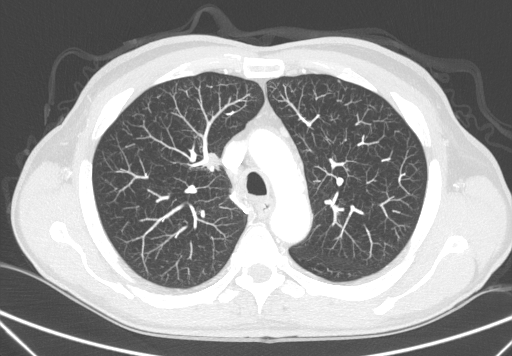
Thoracic CT with intravenous contrast, axial MIP over 11 mm, lung window.
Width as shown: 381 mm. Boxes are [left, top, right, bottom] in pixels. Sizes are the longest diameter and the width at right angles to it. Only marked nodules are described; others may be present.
On this image: There is a solid nodule in the upper zone of the right lung, measuring about 1.4 x 1.2 cm. It lies within [205, 153, 221, 167].
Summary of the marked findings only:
Solid nodule in the right upper lung, 1.4 cm.